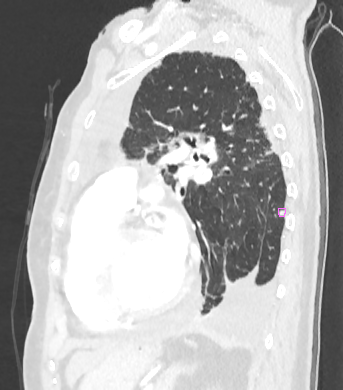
CT of the chest, contrast-enhanced, sagittal reformat, lung window (level -600, width 1500 HU).
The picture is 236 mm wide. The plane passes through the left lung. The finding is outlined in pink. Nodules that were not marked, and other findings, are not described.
- Findings: There is a lung nodule in the left lung, posteriorly, measuring about 0.5 x 0.5 cm.